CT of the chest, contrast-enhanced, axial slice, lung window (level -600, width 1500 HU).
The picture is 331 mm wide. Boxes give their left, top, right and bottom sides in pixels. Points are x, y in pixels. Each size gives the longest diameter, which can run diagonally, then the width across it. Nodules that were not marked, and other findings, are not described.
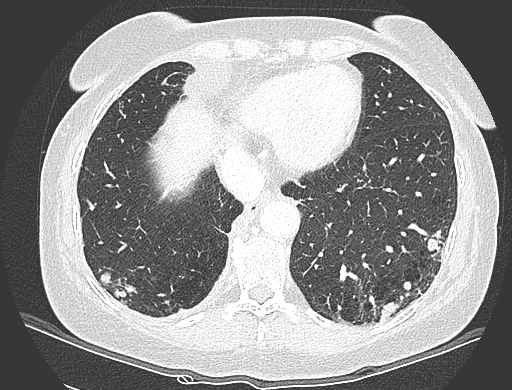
Description: At least seven nodules are seen on this slice. (1) Solid nodule, 9 mm, in the right lower lobe, posterior, within left=100, top=272, right=111, bottom=285. (2) 8 by 6 mm solid nodule in the right lower lobe, posteriorly, within left=114, top=289, right=125, bottom=297. (3) Solid nodule, 7 by 4 mm, in the right lower lobe, posteriorly, within left=126, top=285, right=136, bottom=291. (4) Nodule, 4 mm, in the right lower lung, posteriorly, peripheral, at (166, 302). (5) 16 by 8 mm solid nodule in the left lower lobe, posteriorly, within left=380, top=302, right=399, bottom=321. (6) 6 mm solid nodule in the left lower lobe, posterior, within left=404, top=282, right=411, bottom=290. (7) 13 by 8 mm cluster of touching nodules or irregular nodule in the left lower lung, within left=428, top=234, right=441, bottom=251.
Impression: Multiple pulmonary nodules in both lungs, up to 16 mm here.